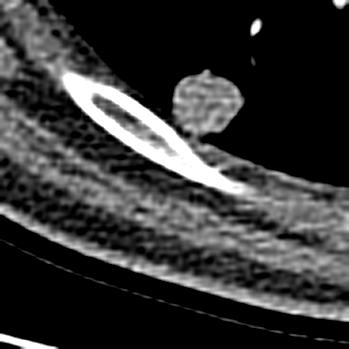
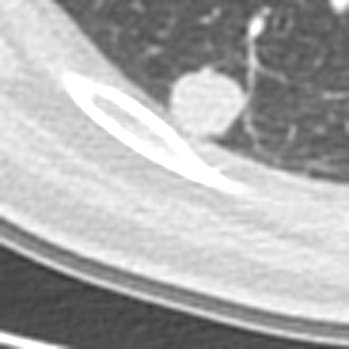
CT of the lungs, multiplanar views of a nodule.
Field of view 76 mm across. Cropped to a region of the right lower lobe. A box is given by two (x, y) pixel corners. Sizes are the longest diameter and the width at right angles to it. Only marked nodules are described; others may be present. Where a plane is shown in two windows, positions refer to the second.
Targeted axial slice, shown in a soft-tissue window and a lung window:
A solid nodule is seen in the right lower lobe, abutting the pleura; it measures about 1.7 x 1.7 cm on this slice. It is of uniform soft-tissue density and hides the vessels within it. On the soft-tissue window it remains visible, about 40 HU. Position: (167, 72)-(242, 139).
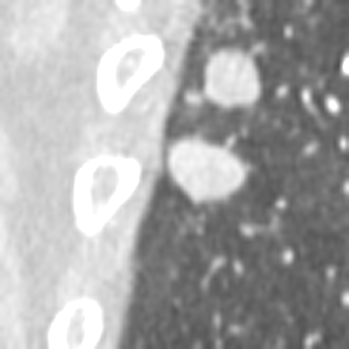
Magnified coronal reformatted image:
Two nodules are seen on this plane. (1) 1.9 x 1.5 cm solid nodule in the right lower lobe, within (170, 138)-(248, 201). (2) 1.7 x 1.3 cm solid nodule in the right lung, within (189, 55)-(264, 105).
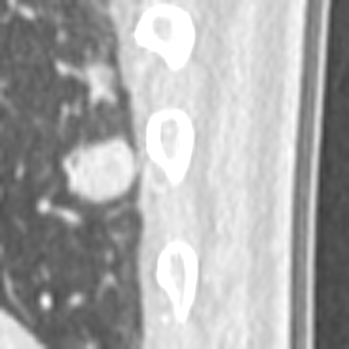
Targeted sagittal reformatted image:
At least two nodules are seen on this plane. (1) Cluster of touching nodules or irregular nodule, 1.1 x 0.7 cm, in the right lung, within (85, 60)-(120, 105). (2) 1.7 x 1.5 cm solid nodule in the right lower lobe, within (70, 138)-(138, 201).
Conclusion: These slices show multiple nodules in the right lung.